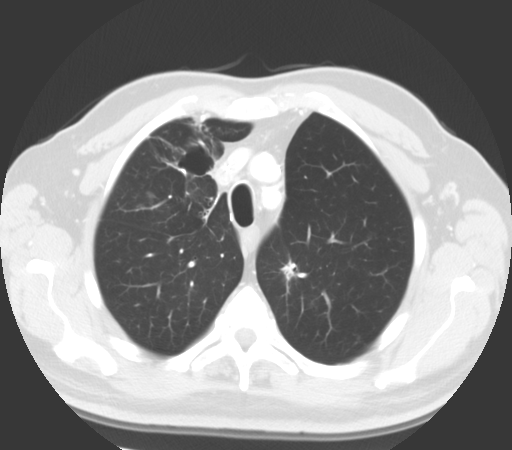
CT of the chest, contrast-enhanced, axial image through the upper lungs, lung window (level -600, width 1500 HU).
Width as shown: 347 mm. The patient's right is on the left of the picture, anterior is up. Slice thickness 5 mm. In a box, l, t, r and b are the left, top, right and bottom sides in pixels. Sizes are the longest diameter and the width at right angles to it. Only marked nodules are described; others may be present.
- Findings: A solid pulmonary nodule is seen in the left upper lobe, away from the chest wall; it measures about 13 by 10 mm on this slice.
- Appearance: It is of uniform soft-tissue density and hides the vessels within it.
- Position: Its bounding box is l=281, t=261, r=296, b=279.